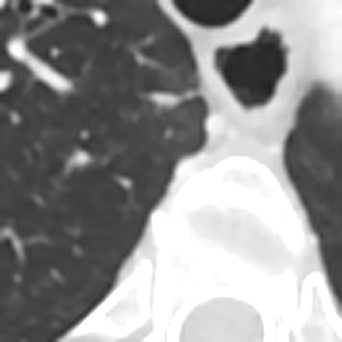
CT of the chest, targeted axial image, lung window settings.
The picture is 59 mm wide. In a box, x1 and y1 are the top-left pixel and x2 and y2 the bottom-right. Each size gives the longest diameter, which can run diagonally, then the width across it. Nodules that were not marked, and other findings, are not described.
This slice shows a solid nodule of about 6 by 4 mm in the lung. It lies within x1=146 y1=92 x2=183 y2=110.